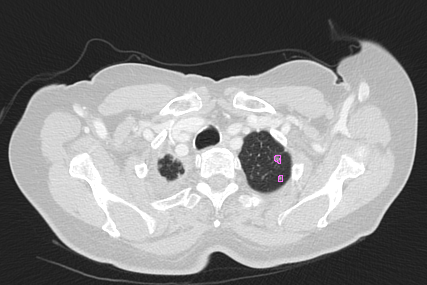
CT of the chest with intravenous contrast, transverse slice, lung window.
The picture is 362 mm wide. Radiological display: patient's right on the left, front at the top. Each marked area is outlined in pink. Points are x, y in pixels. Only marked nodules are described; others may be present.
Description: There are two pulmonary nodules on this slice. (1) Pulmonary nodule, 6 by 4 mm, in the left apical lung, at (277, 157). (2) 4 mm pulmonary nodule in the left apical lung, posterior, subpleural, at (280, 178).
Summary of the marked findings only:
Multiple pulmonary nodules in the left lung, up to 6 mm here.